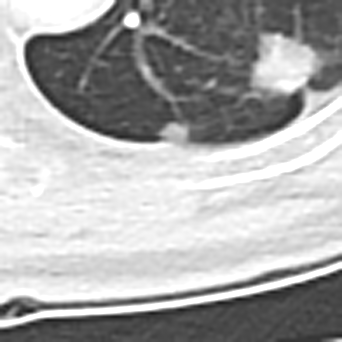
Chest CT, targeted axial slice, lung window.
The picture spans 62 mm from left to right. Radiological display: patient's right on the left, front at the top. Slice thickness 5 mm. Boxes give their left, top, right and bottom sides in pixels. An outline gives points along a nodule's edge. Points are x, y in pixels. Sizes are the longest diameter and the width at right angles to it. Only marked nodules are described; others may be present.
Two nodules are seen on this slice. (1) 0.7 x 0.4 cm nodule, abutting the pleura, within left=157, top=126, right=193, bottom=142. (2) 1.4 x 1.2 cm solid nodule, outline (260, 35) (251, 66) (252, 86) (279, 97) (293, 95) (315, 73) (320, 57) (309, 46) (280, 35).